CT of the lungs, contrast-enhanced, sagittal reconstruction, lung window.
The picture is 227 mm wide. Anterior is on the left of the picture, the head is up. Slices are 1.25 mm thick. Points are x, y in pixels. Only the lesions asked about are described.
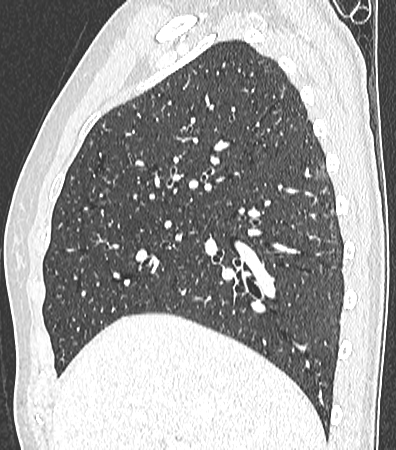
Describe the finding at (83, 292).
Nodule in the lung, anterior, about 0.3 x 0.3 cm.